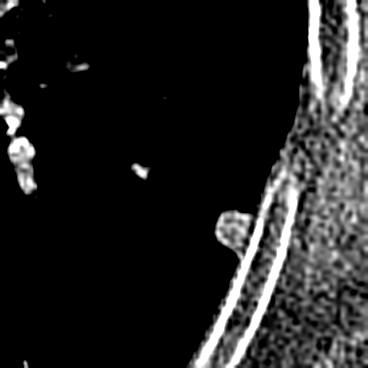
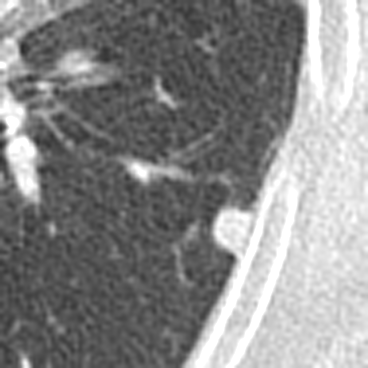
Thoracic CT, one nodule in several planes.
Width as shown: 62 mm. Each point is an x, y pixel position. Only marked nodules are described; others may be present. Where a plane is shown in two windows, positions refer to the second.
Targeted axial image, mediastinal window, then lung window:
There is a solid nodule in the lung, against the costal pleura, measuring about 9 by 6 mm. It is of uniform soft-tissue density and hides the vessels within it. It lies at (232, 225).
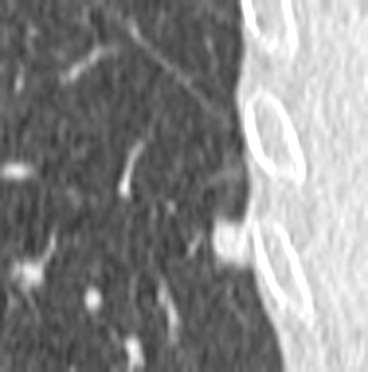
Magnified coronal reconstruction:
A solid nodule is seen in the lung; it measures about 10 by 7 mm on this plane.
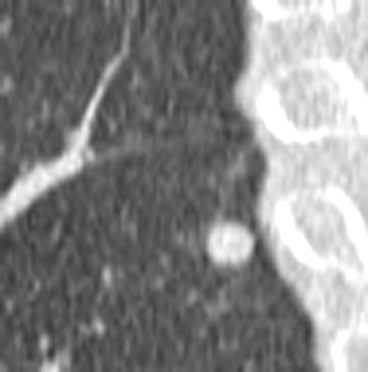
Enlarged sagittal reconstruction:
A solid nodule is seen in the lung; it measures about 10 by 9 mm on this plane. Location on the image: (230, 244).
IMPRESSION: Solid nodule in the lung. It is 9 by 6 mm at its widest and spans 9 mm craniocaudally.